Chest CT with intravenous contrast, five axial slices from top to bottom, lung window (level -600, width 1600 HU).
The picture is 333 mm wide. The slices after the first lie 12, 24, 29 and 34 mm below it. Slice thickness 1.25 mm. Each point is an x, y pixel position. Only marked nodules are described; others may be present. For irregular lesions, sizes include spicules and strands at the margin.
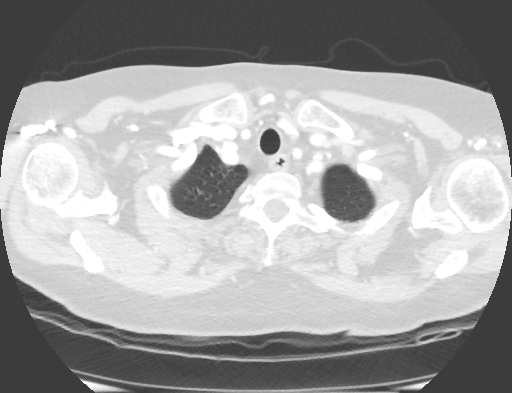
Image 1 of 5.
No marked nodule on this slice.
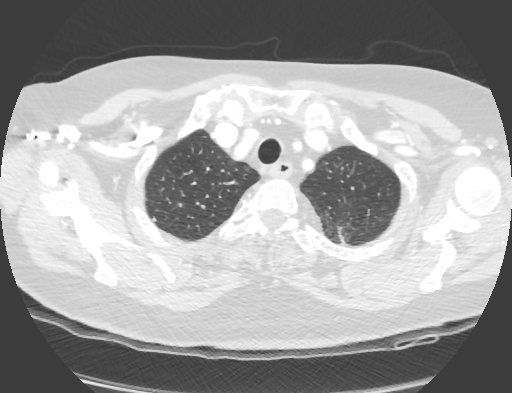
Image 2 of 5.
This slice shows a nodule of about 0.3 x 0.2 cm in the right upper lobe, posterior, against the costal pleura. It lies at (154, 219).
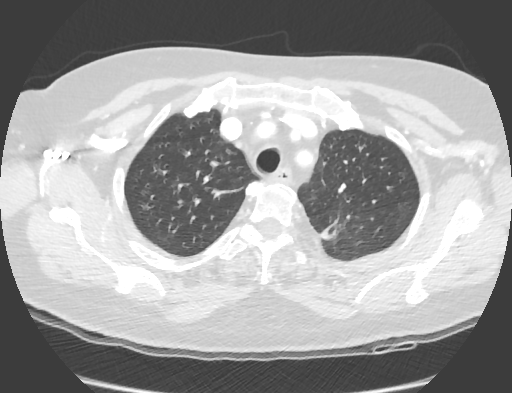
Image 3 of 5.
This slice shows a solid nodule of about 1.0 x 0.8 cm in the left upper lobe. Location on the image: (325, 235).
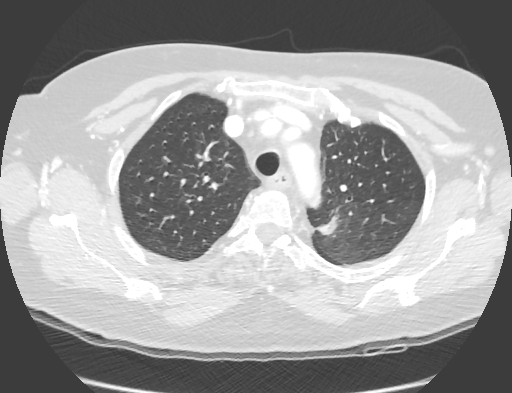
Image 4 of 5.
This slice shows a solid nodule of about 1.6 x 0.9 cm in the left upper lobe. Location on the image: (328, 229).
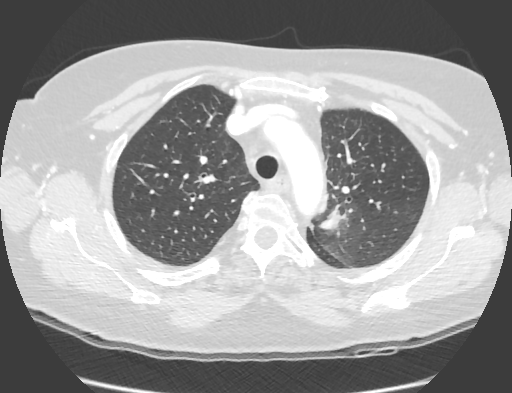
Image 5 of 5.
This slice shows a solid nodule of about 1.6 x 1.0 cm in the left upper lobe. Location on the image: (330, 224).
Summary: These slices show two nodules, one in each lung.